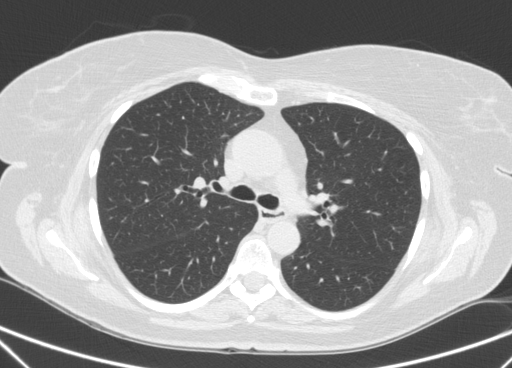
Thoracic CT without contrast, six axial slices from top to bottom, lung window.
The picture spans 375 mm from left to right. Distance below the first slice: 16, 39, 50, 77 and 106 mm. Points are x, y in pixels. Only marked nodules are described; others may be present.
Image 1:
No nodule is recorded at this level.
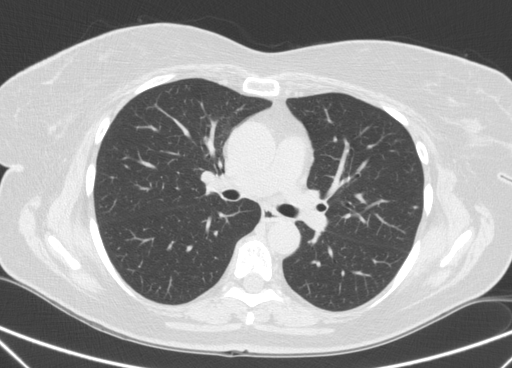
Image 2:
Nodule in the left mid lung, peripheral, about 5 x 3 mm. It lies about 3 mm from the chest wall pleura. It lies at (415, 208).
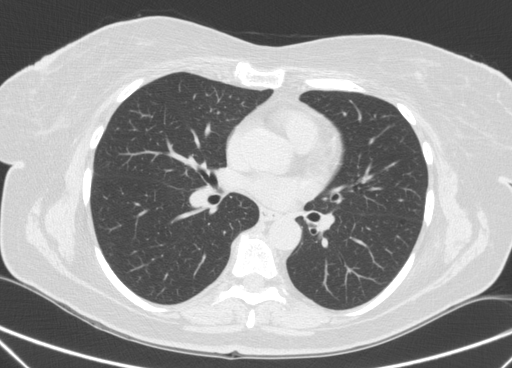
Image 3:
No nodule is marked on this slice.
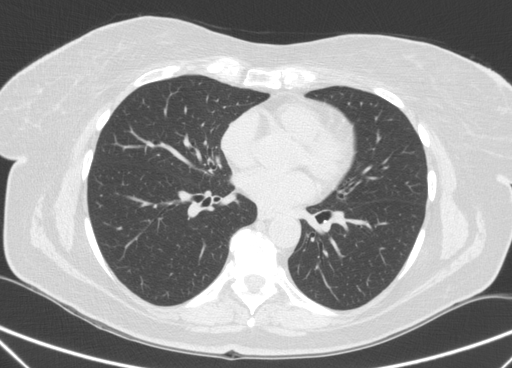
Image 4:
No nodule is recorded at this level.
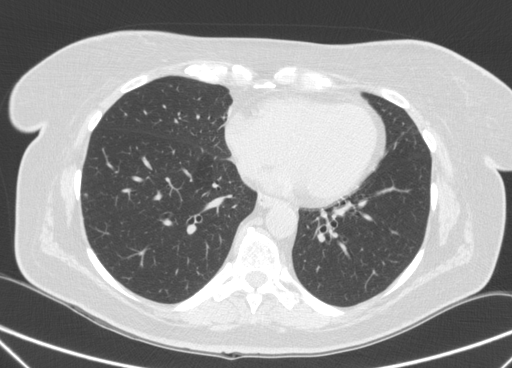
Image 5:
This slice shows a nodule of about 4 mm in the right lower lung. Location on the image: (86, 195).
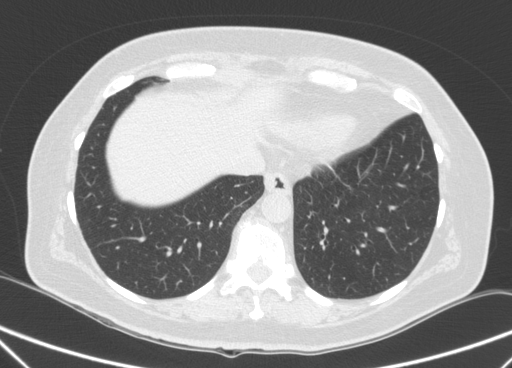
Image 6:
No marked nodule on this slice.
Conclusion: These slices show two nodules, one in each lung.